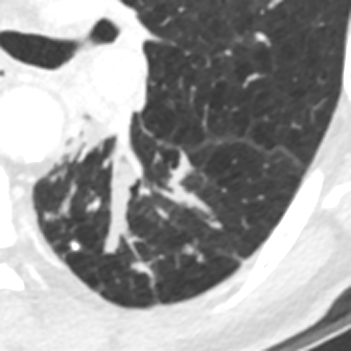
CT of the chest, series of eight magnified axial images, cranial to caudal, lung window.
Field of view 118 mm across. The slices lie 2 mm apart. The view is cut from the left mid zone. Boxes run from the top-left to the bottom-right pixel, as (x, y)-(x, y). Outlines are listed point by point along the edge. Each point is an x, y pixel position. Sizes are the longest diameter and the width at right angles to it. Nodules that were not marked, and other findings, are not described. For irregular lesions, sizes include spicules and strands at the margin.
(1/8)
At least two nodules are seen on this slice. (1) Solid lesion, 8 mm, in the left mid lung, within (88, 123)-(108, 145). (2) 29 x 7 mm band-like opacity in the mid zone of the left lung, outline (130, 167) (122, 167) (115, 182) (112, 250) (124, 231) (122, 208) (129, 186) (136, 176).
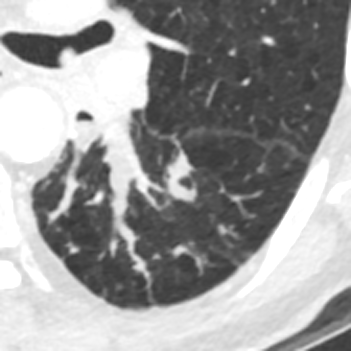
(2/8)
This slice shows at least two nodules. (1) Solid lesion, 9 mm, in the mid zone of the left lung, within (77, 127)-(99, 149). (2) 25 x 8 mm irregular nodule or cluster of touching nodules in the mid zone of the left lung, within (107, 140)-(134, 214).
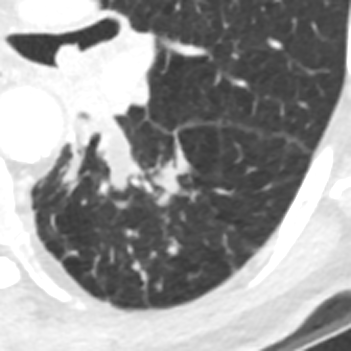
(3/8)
Solid lesion in the mid zone of the left lung, about 17 x 9 mm. It lies within (107, 136)-(131, 187).
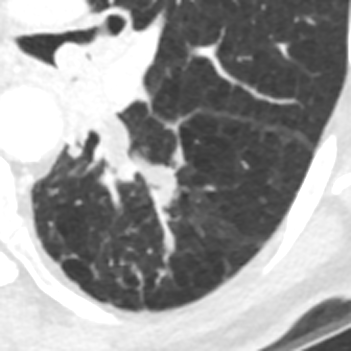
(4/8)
An irregular mass or group of merging nodules is seen in the mid zone of the left lung; it measures about 34 x 15 mm on this slice. Its edge follows (110, 119) (102, 133) (107, 158) (118, 166) (132, 162) (160, 188) (159, 195) (166, 201) (174, 189) (170, 172) (132, 161) (124, 130) (115, 119).
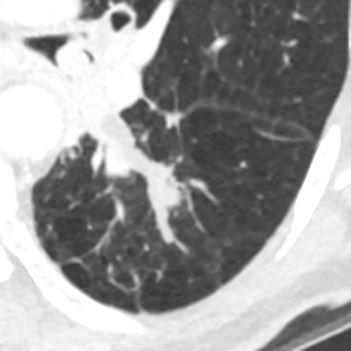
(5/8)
There is an elongated opacity in the left mid lung, measuring about 38 x 12 mm. It is dense throughout, with no ground-glass part. Its outline runs through (109, 117) (107, 135) (130, 162) (148, 174) (148, 183) (162, 217) (164, 208) (177, 202) (176, 194) (166, 186) (168, 174) (138, 154) (118, 118).
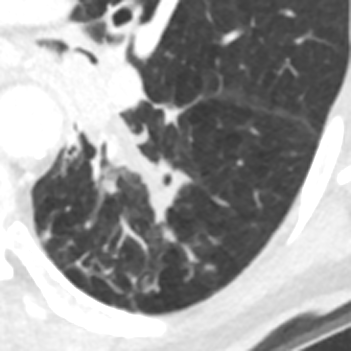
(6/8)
An elongated, band-like lesion is seen in the left mid lung; it measures about 38 x 12 mm on this slice. Its edge follows (109, 121) (109, 135) (117, 145) (119, 159) (142, 178) (160, 222) (172, 201) (174, 191) (162, 187) (160, 170) (139, 151) (124, 126) (117, 119).
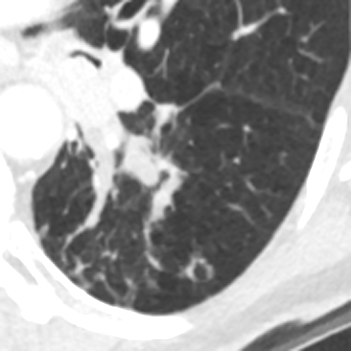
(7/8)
Solid lesion in the left mid zone, about 15 x 9 mm. It lies within (127, 140)-(154, 181).
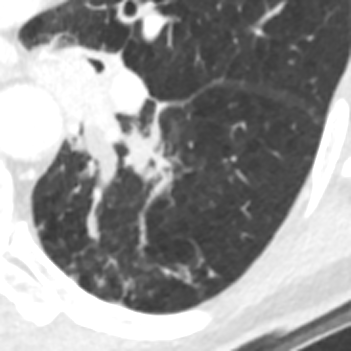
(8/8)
There are two pulmonary nodules on this slice. (1) Solid lesion, 19 x 8 mm, in the left lung, abutting the mediastinal or hilar structures, within (86, 127)-(116, 181). (2) 12 x 10 mm solid lesion in the left mid lung, within (127, 135)-(156, 168).
Conclusion: Multiple pulmonary lesions in the left lung.